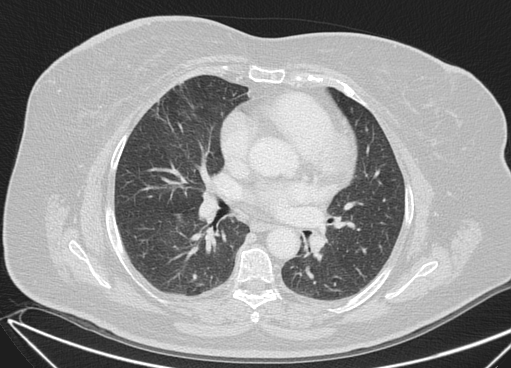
CT of the lungs, seven axial slices from top to bottom, lung window settings.
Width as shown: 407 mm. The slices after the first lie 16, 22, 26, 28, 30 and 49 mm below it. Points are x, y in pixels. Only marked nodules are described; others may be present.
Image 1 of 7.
No marked nodule on this slice.
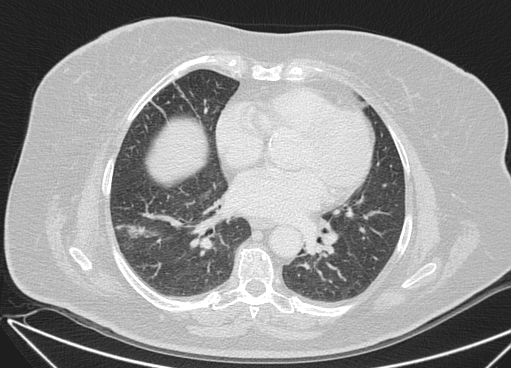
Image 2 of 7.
This slice shows a mass of about 15 by 12 mm in the right lung, posterior. It lies at (133, 232).
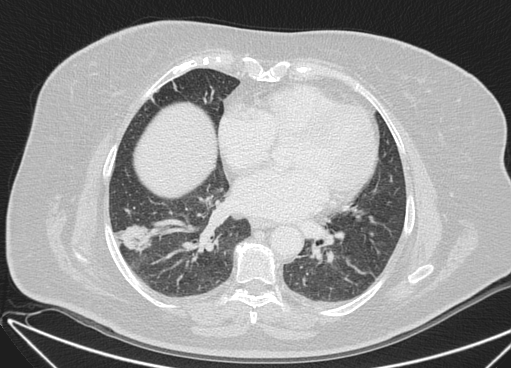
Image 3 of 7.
A mass is seen in the right lung, posteriorly; it measures about 31 by 23 mm on this slice. It lies at (138, 238).
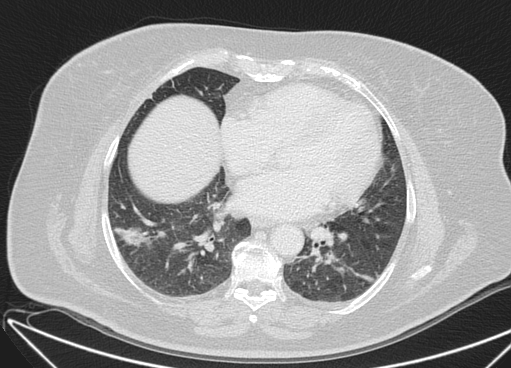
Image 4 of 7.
Mass in the right lung, posteriorly, about 32 by 16 mm. Location on the image: (132, 236).
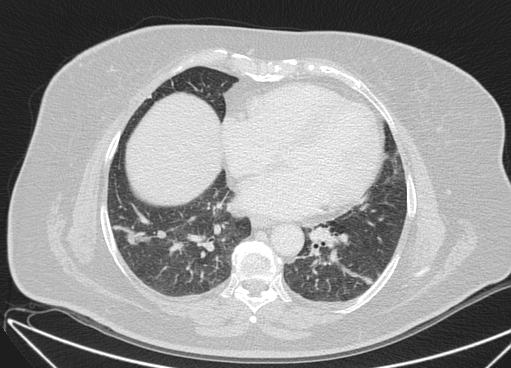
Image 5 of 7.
This slice shows a mass of about 32 by 13 mm in the right lung, posterior. It lies at (134, 238).
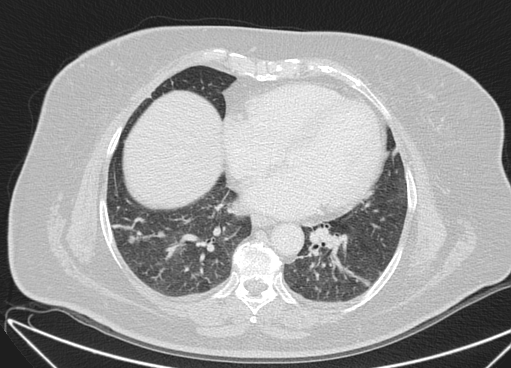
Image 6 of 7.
Mass in the right lung, posterior, about 18 by 8 mm. Position: (132, 240).
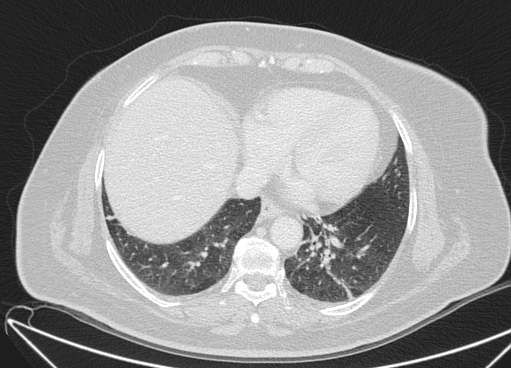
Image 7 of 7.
No nodule is marked on this slice.
Summary: Mass in the right lung, up to 32 mm on these images.